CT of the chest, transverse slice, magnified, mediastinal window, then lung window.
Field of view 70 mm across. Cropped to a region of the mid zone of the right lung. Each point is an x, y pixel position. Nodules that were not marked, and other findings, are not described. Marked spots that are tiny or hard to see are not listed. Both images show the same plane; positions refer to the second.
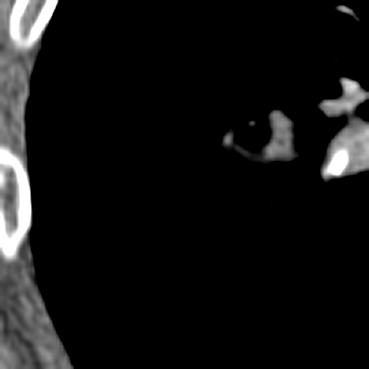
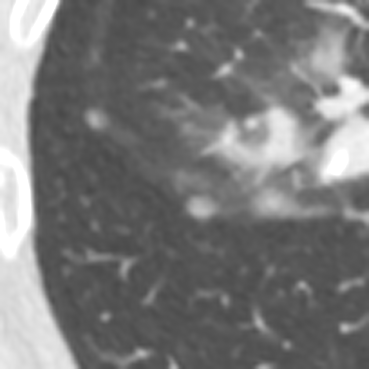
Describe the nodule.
Nodule in the mid zone of the right lung, away from the chest wall, about 6 mm.
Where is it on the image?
Position: (204, 206).